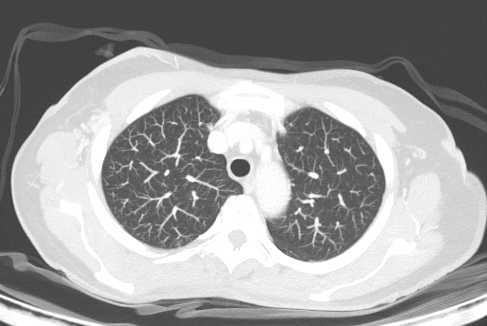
Thoracic CT, contrast-enhanced, axial MIP over 9 mm, lung window (level -600, width 1600 HU).
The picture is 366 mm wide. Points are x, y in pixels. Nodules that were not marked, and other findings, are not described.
- Findings: There are two pulmonary nodules on this projection. (1) 6 mm nodule in the right upper zone, anteriorly, at (211, 127). (2) 15 by 9 mm lesion in the left upper lobe, anteriorly, at (281, 128).
- Impression: Multiple pulmonary nodules in both lungs, up to 15 mm here.